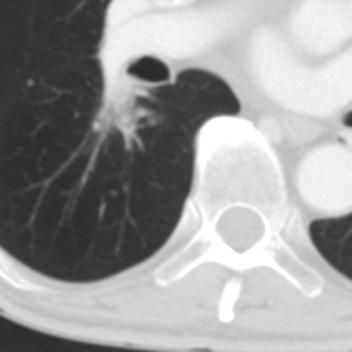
Chest CT, axial slice, magnified, lung window (level -450, width 1500 HU).
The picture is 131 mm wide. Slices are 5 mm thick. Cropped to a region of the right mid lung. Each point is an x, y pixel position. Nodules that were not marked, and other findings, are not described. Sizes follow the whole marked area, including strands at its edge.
This slice shows at least two nodules. (1) Nodule, 3 mm, in the right lung, surrounded by aerated lung, at (28, 83). (2) Irregular nodule or cluster of touching nodules, 26 by 22 mm, in the right mid zone, at (120, 113).